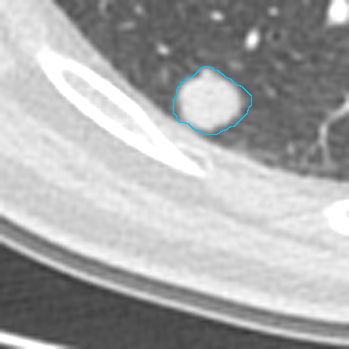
CT of the lungs, magnified axial image, lung window settings.
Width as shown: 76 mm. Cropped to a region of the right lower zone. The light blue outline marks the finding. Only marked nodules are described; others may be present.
{"findings": "This slice shows a solid nodule of about 17 by 14 mm in the right lower zone, against the costal pleura.", "appearance": "It is of uniform soft-tissue density and hides the vessels within it."}